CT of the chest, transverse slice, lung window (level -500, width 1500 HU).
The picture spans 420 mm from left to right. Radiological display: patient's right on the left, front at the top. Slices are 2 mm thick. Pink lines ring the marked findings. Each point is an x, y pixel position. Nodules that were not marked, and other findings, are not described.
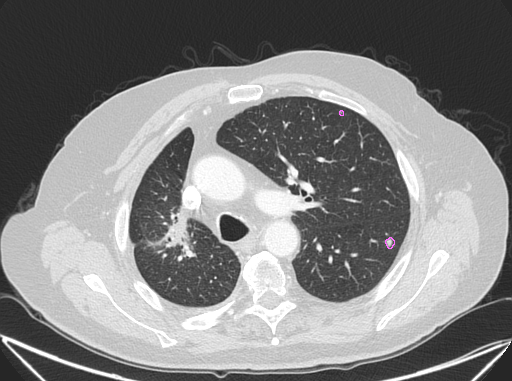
On this image: There are two pulmonary nodules on this slice. (1) Lung nodule, 0.3 x 0.2 cm, in the left upper lung, anteriorly, at (341, 112). (2) Solid lung nodule, 0.7 x 0.6 cm, in the left lung, close to the pleura, at (390, 242).
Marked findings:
Two pulmonary nodules in the left lung, the largest 0.7 cm on this slice.